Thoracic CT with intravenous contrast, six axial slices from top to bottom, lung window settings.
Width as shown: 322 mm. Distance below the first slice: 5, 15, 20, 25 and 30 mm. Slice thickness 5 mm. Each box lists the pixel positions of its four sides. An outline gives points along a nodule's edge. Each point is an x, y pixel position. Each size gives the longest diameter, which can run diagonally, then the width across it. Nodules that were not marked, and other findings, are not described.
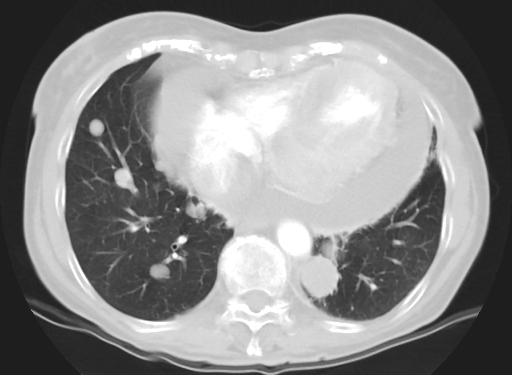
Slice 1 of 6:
There are five pulmonary lesions on this slice. (1) 12 by 9 mm nodule in the lower zone of the right lung, anteriorly, peripheral, within left=90, top=119, right=103, bottom=136. (2) Nodule, 18 by 12 mm, in the lower zone of the right lung, away from the chest wall, outline (119, 168) (115, 172) (114, 181) (121, 187) (135, 191) (135, 183) (129, 171) (124, 167). (3) 13 by 9 mm nodule in the right lower lung, posteriorly, outline (151, 266) (150, 274) (152, 276) (162, 279) (166, 279) (168, 277) (168, 270) (164, 266) (158, 264). (4) 16 by 11 mm nodule in the lower zone of the right lung, outline (186, 205) (187, 212) (190, 215) (204, 221) (206, 220) (206, 212) (202, 202) (197, 205) (189, 202). (5) 40 by 24 mm solid mass in the basal zone of the left lung, within left=301, top=240, right=339, bottom=300.
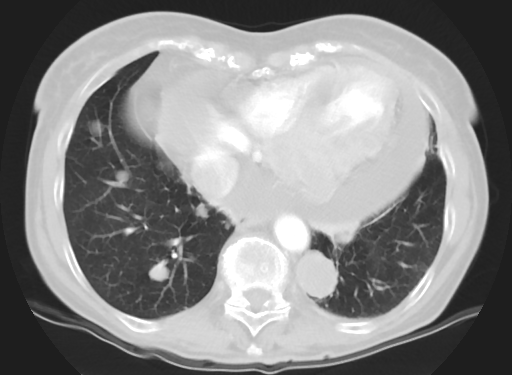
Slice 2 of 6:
This slice shows six pulmonary lesions. (1) 12 by 10 mm nodule in the right lower lung, anterior, peripheral, outline (98, 121) (93, 121) (90, 126) (90, 134) (93, 138) (100, 136) (104, 131) (104, 125). (2) Nodule, 10 by 9 mm, in the right lower zone, outline (117, 169) (118, 170) (115, 173) (116, 180) (124, 183) (129, 178) (126, 169). (3) 14 by 12 mm nodule in the lower zone of the right lung, posterior, away from the chest wall, outline (152, 265) (148, 269) (148, 274) (152, 279) (158, 282) (166, 281) (170, 274) (167, 265) (160, 263). (4) Nodule, 10 by 9 mm, in the right lower zone, within left=196, top=204, right=209, bottom=219. (5) 4 mm nodule in the right basal lung, at (227, 226). (6) Solid mass, 33 by 28 mm, in the basal zone of the left lung, within left=295, top=248, right=339, bottom=299.
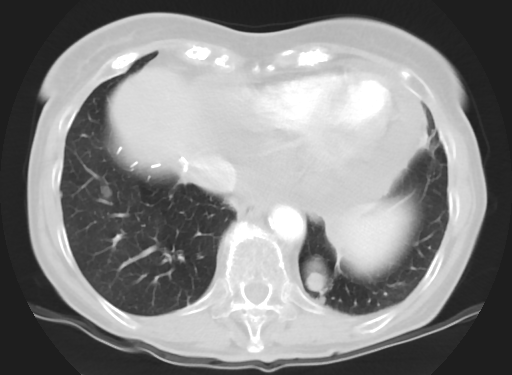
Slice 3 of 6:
There are two pulmonary nodules on this slice. (1) Nodule, 11 by 8 mm, in the right basal zone, away from the chest wall, within left=100, top=184, right=113, bottom=199. (2) 23 by 18 mm solid nodule in the left basal zone, within left=302, top=257, right=329, bottom=293.
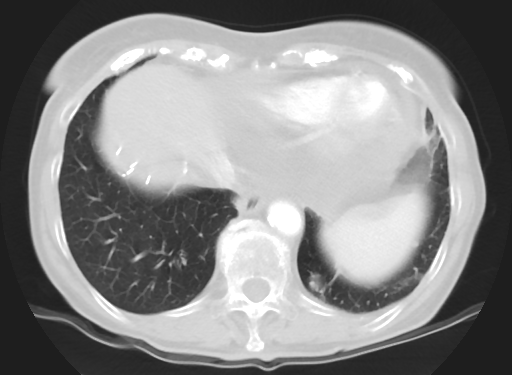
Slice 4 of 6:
There is a solid nodule in the left basal zone, measuring about 12 by 10 mm. Location on the image: left=309, top=273, right=323, bottom=291.
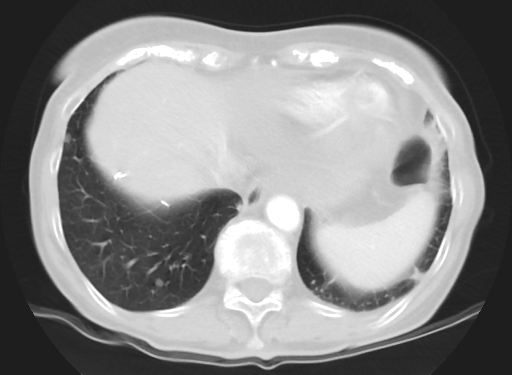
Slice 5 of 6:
There are two pulmonary nodules on this slice. (1) Nodule, 5 mm, in the right basal zone, anteriorly, at (68, 138). (2) 6 mm nodule in the right basal zone, posteriorly, within left=154, top=277, right=163, bottom=286.
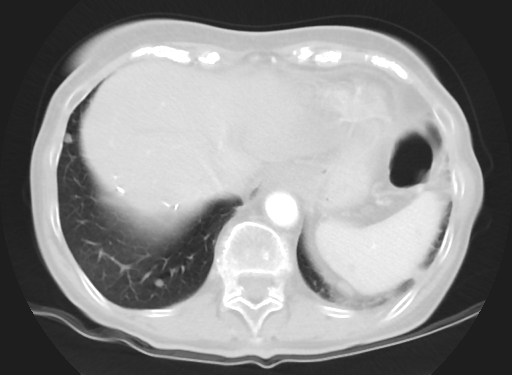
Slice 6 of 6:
Two nodules are seen on this slice. (1) Nodule, 6 mm, in the right basal zone, anteriorly, in contact with the chest wall pleura, within left=64, top=134, right=71, bottom=143. (2) 6 mm nodule in the right basal zone, posterior, within left=155, top=278, right=163, bottom=286.
IMPRESSION: Multiple pulmonary lesions in both lungs.